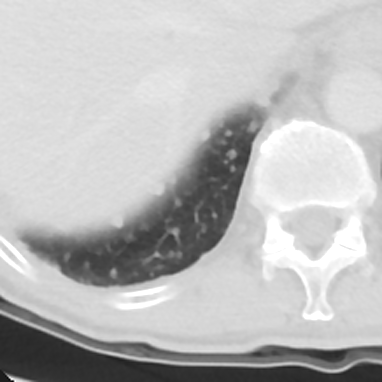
Thoracic CT, series of three enlarged axial images, cranial to caudal, lung window (level -450, width 1500 HU).
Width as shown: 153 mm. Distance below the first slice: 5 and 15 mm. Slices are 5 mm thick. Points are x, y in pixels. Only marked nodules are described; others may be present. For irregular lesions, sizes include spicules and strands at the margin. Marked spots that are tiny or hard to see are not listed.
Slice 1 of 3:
At least six nodules are seen on this slice. (1) 4 mm nodule, subpleural, at (113, 272). (2) 7 by 5 mm lesion, at (174, 254). (3) 5 by 3 mm nodule, at (176, 231). (4) 4 mm nodule, at (178, 203). (5) Cluster of touching nodules or irregular nodule, 16 by 7 mm, at (234, 154). (6) Nodule, 6 by 4 mm, at (254, 126).
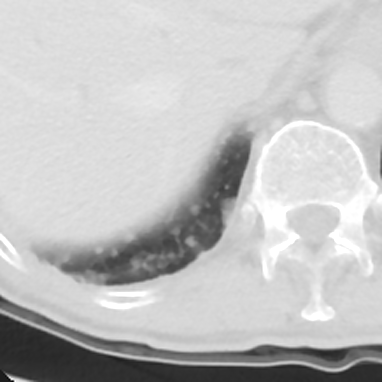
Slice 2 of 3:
At least four nodules are seen on this slice. (1) Irregular nodule or cluster of touching nodules, 30 by 10 mm, at (151, 262). (2) 5 mm nodule, at (177, 232). (3) 6 by 4 mm nodule, at (196, 210). (4) Nodule, 13 by 6 mm, at (226, 203).
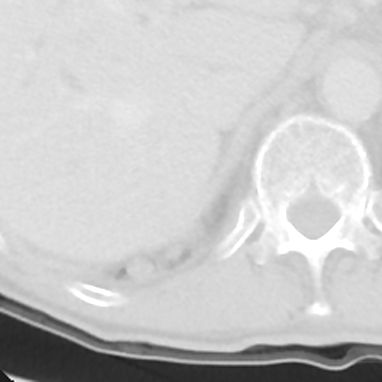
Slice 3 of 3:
Lesion in the lung, about 13 by 7 mm.
Conclusion: These slices show multiple nodules.